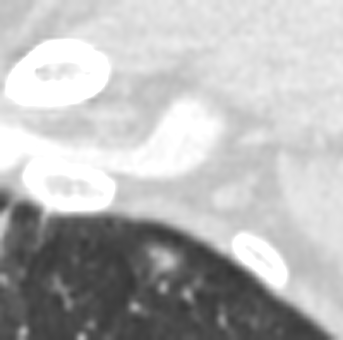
CT of the chest, enlarged coronal reconstruction, lung window settings.
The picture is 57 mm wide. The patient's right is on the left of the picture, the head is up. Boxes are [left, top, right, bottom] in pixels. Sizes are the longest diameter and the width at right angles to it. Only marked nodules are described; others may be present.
Findings: A nodule is seen in the lung; it measures about 3 mm on this plane. Its bounding box is [160, 251, 176, 267].